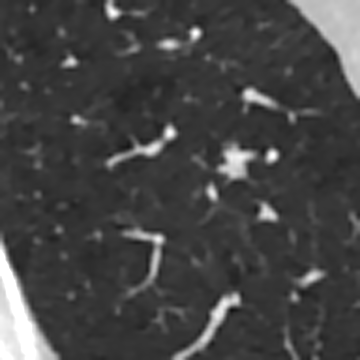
CT of the lungs, four magnified axial slices from top to bottom, lung window (level -450, width 1500 HU).
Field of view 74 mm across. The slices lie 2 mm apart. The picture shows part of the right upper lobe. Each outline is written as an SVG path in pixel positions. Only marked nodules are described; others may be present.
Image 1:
There is a solid lung nodule in the right upper lobe, measuring about 8 mm. This slice passes near its upper edge. Its outline runs through M236 144L223 153L218 170L239 181L246 178L254 156Z.
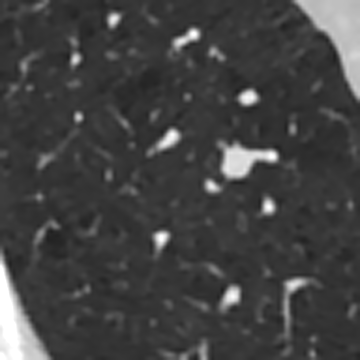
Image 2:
Solid lung nodule in the right upper lobe, about 9 mm. Outline: M219 144L221 169L232 183L246 178L261 159L259 150H246L238 143Z.
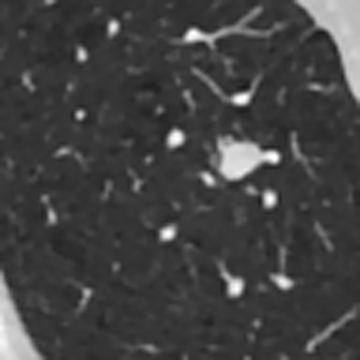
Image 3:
There is a solid lung nodule in the right upper lobe, measuring about 10 by 9 mm. Its outline runs through M224 135L218 144L221 172L227 179H244L265 159V152L257 143L237 142Z.
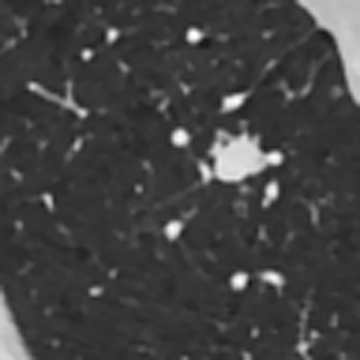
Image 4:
There is a solid lung nodule in the right upper lobe, surrounded by aerated lung, measuring about 13 by 11 mm. It is of uniform soft-tissue density and hides the vessels within it. Outline: M210 148L214 177L220 183H240L269 166L252 135L219 132Z.
Conclusion: Solid lung nodule in the right upper lobe, up to 13 mm on these images.